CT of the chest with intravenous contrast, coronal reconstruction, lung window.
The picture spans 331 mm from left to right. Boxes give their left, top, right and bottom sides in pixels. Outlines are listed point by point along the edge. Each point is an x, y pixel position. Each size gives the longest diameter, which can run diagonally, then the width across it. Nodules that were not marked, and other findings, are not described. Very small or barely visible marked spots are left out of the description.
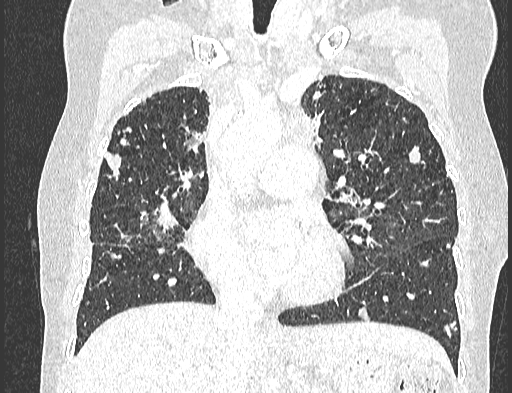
At least six nodules are seen on this plane. (1) Solid lung nodule, 19 x 10 mm, in the right lung, outline (107, 152) (105, 157) (108, 161) (108, 165) (113, 170) (113, 175) (118, 178) (120, 173) (121, 158) (119, 155) (112, 155) (111, 153). (2) 5 mm lung nodule in the right upper lung, at (123, 140). (3) Lung nodule, 3 mm, in the upper zone of the right lung, at (124, 131). (4) 10 x 7 mm lung nodule in the lower zone of the left lung, within left=359, top=306, right=369, bottom=319. (5) Lung nodule, 12 x 9 mm, in the left lung, within left=409, top=147, right=421, bottom=163. (6) Lung nodule, 5 mm, in the left lower zone, within left=447, top=325, right=454, bottom=329.